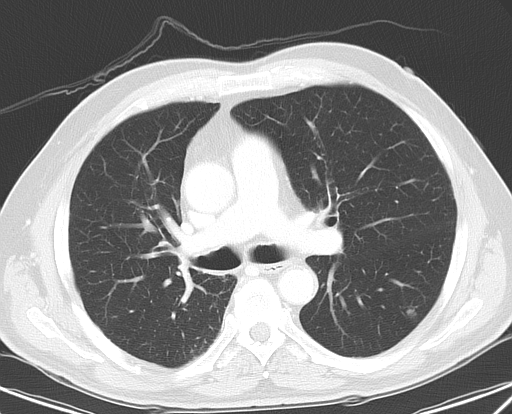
Thoracic CT with intravenous contrast, axial image, lung window settings.
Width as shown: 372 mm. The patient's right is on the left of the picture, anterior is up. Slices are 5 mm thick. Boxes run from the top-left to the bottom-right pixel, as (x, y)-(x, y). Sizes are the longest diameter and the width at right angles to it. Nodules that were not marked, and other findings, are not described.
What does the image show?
There is a nodule in the left lung, posteriorly, measuring about 7 mm.
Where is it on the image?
It lies within (407, 310)-(416, 317).